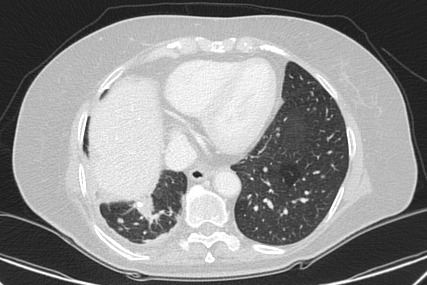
Thoracic CT with intravenous contrast, axial image, lung window (level -450, width 1500 HU).
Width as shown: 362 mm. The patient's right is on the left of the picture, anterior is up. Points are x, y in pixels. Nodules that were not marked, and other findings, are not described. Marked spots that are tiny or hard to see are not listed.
At least six nodules are seen on this slice. (1) 5 mm nodule in the left lower zone, surrounded by aerated lung, at (265, 169). (2) 3 mm nodule in the lower zone of the left lung, surrounded by aerated lung, at (278, 128). (3) 4 mm nodule in the left lower zone, surrounded by aerated lung, at (278, 135). (4) Nodule, 4 mm, in the left lower zone, posterior, subpleural, at (284, 239). (5) Nodule, 3 mm, in the lower zone of the left lung, anteriorly, surrounded by aerated lung, at (308, 109). (6) Nodule, 4 mm, in the lower zone of the left lung, at (323, 176).